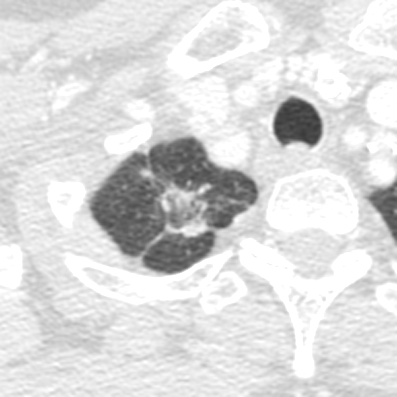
CT of the lungs, six enlarged axial slices from top to bottom, lung window.
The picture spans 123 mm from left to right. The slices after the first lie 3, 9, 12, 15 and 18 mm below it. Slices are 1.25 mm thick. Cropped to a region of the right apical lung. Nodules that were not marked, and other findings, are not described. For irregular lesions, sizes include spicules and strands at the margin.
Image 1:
There is a solid lung mass in the right apical zone, measuring about 12 x 5 mm in its largest part. On this slice it appears as two separate parts.
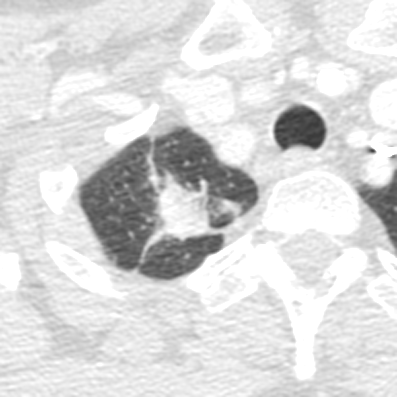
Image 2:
About 21 x 15 mm here.
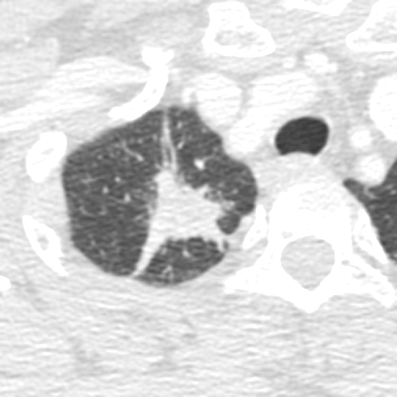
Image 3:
About 35 x 29 mm here.
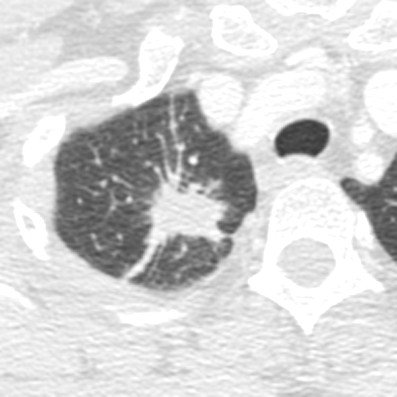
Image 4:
At this level it is about 27 x 26 mm. It is of uniform soft-tissue density and hides the vessels within it.
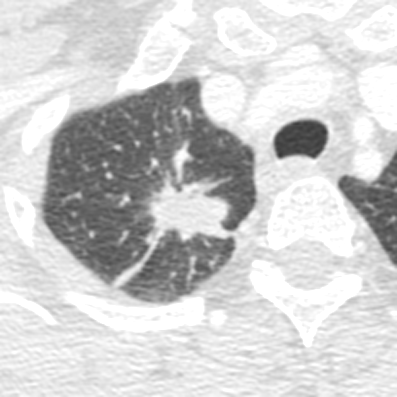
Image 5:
It measures about 26 x 21 mm on this slice.
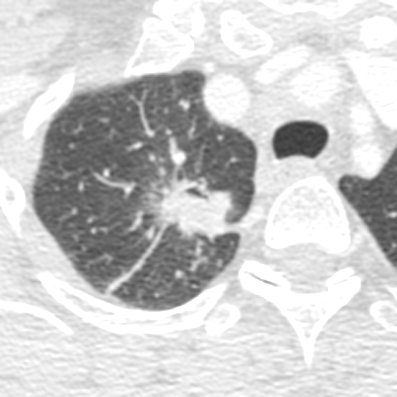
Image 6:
It measures about 24 x 17 mm on this slice.
IMPRESSION: Solid lung mass in the right apical lung, up to 35 mm on these images.